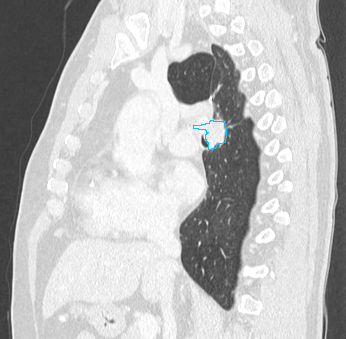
CT of the chest with intravenous contrast, sagittal reformatted image, lung window.
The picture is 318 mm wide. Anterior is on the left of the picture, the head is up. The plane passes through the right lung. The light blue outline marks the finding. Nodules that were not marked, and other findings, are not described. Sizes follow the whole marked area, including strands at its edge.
Lobulated or irregular solid lung mass in the mid zone of the right lung, about 31 x 27 mm. It is of uniform soft-tissue density and hides the vessels within it.